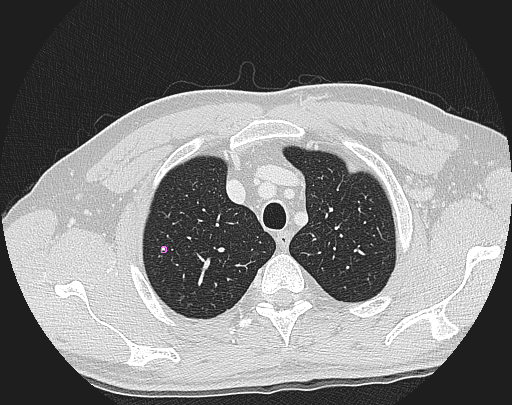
CT of the lungs, contrast-enhanced, transverse slice, lung window (level -450, width 1500 HU).
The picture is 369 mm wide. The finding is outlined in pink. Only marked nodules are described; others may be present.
On this image: This slice shows a nodule of about 0.4 x 0.3 cm in the right upper zone.
IMPRESSION: Right upper lung: nodule, mean diameter 0.3 cm.